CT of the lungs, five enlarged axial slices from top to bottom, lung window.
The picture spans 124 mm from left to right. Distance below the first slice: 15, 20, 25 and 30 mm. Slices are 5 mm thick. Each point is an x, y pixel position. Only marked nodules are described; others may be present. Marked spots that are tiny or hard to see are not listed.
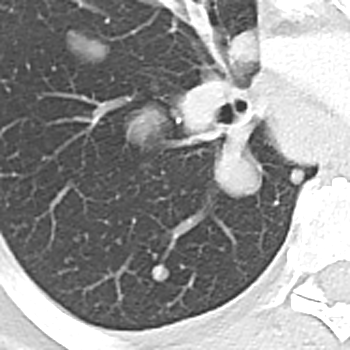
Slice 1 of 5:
Five nodules are seen on this slice. (1) Nodule, 1.7 x 1.0 cm, at (88, 52). (2) Solid nodule, 1.8 x 1.4 cm, at (143, 129). (3) Nodule, 0.6 x 0.6 cm, away from the chest wall, at (160, 273). (4) Nodule, 1.3 x 1.0 cm, against the mediastinum or hilum, at (246, 50). (5) Nodule, 0.6 x 0.6 cm, at (295, 177).
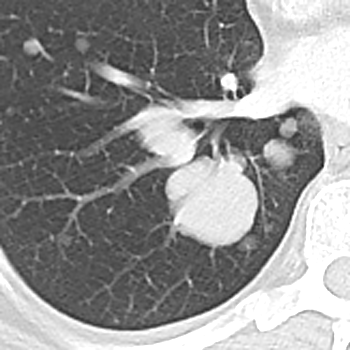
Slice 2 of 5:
This slice shows six pulmonary lesions. (1) 0.8 x 0.7 cm nodule, away from the chest wall, at (32, 45). (2) 0.6 x 0.6 cm nodule, surrounded by aerated lung, at (82, 46). (3) 2.4 x 1.8 cm solid nodule, at (166, 135). (4) Solid mass, 3.6 x 3.2 cm, at (213, 202). (5) Nodule, 1.2 x 1.0 cm, at (276, 154). (6) Nodule, 0.8 x 0.6 cm, at (287, 127).
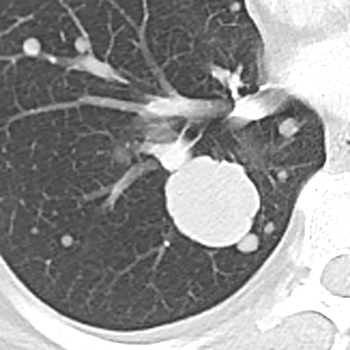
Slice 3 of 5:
At least six lesions are seen on this slice. (1) 0.6 x 0.6 cm nodule, away from the chest wall, at (33, 48). (2) 0.5 x 0.4 cm nodule, surrounded by aerated lung, at (67, 241). (3) 0.6 x 0.5 cm nodule, surrounded by aerated lung, at (82, 45). (4) Solid mass, 5.4 x 3.0 cm, at (213, 203). (5) 0.4 x 0.4 cm nodule, at (283, 177). (6) 0.8 x 0.6 cm nodule, at (288, 129).
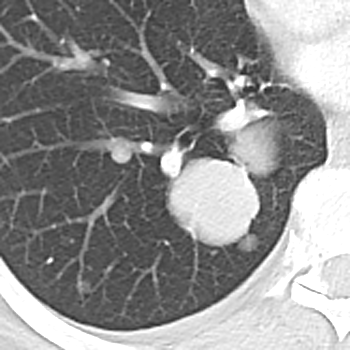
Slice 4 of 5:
Two lesions are seen on this slice. (1) 0.9 x 0.7 cm nodule, surrounded by aerated lung, at (122, 154). (2) Solid mass, 5.2 x 4.0 cm, at (214, 201).
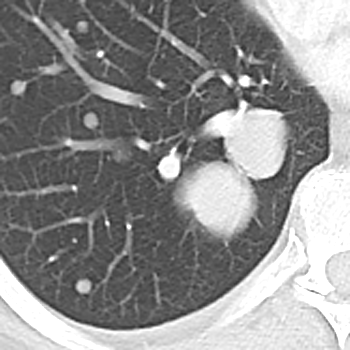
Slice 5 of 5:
Five lesions are seen on this slice. (1) 0.6 x 0.5 cm nodule, surrounded by aerated lung, at (19, 88). (2) 0.5 x 0.5 cm nodule, away from the chest wall, at (84, 27). (3) 0.6 x 0.5 cm nodule, subpleural, at (84, 286). (4) Nodule, 0.5 x 0.4 cm, at (91, 119). (5) Solid mass, 5.2 x 3.2 cm, at (224, 203).
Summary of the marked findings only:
Multiple pulmonary lesions.